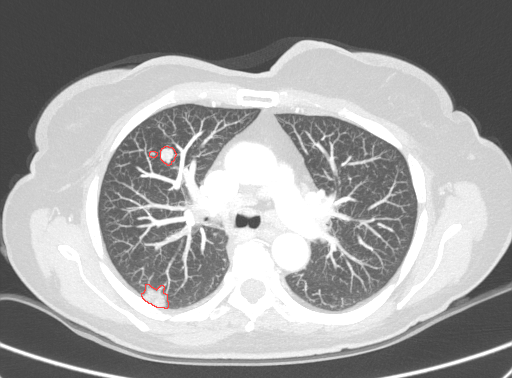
CT of the lungs, axial MIP over 11 mm, lung window settings.
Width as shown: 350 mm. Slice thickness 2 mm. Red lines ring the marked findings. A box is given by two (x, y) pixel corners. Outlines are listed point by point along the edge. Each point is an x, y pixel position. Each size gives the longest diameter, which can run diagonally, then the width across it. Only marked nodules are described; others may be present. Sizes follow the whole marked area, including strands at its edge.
On this image: This projection shows at least three nodules. (1) 4 mm nodule in the right lung, anterior, within (150, 152)-(156, 156). (2) Cluster of touching nodules or irregular nodule, 21 by 15 mm, in the right lung, posterior, outline (146, 285) (146, 290) (142, 294) (143, 297) (157, 306) (166, 307) (166, 295) (162, 293) (163, 287) (161, 286) (156, 291) (148, 285). (3) 12 by 10 mm solid nodule in the right lung, anteriorly, outline (165, 147) (161, 151) (161, 158) (168, 164) (173, 159) (175, 154) (171, 148).
Impression: Multiple pulmonary nodules in the right lung, up to 21 mm here.